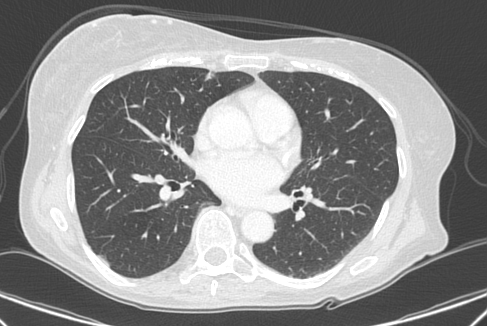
CT of the lungs, transverse slice at the level of the middle lung zones, lung window (level -600, width 1600 HU).
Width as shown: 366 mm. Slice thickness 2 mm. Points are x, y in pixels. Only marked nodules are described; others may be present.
- Findings: Pulmonary nodule in the mid zone of the right lung, anterior, about 9 x 6 mm.
- Position: It lies at (211, 75).